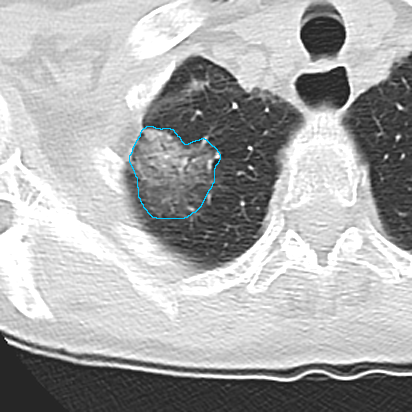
Thoracic CT, magnified axial image, lung window settings.
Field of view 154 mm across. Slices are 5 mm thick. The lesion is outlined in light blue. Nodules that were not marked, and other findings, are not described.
There is a mass in the lung, measuring about 36 by 33 mm.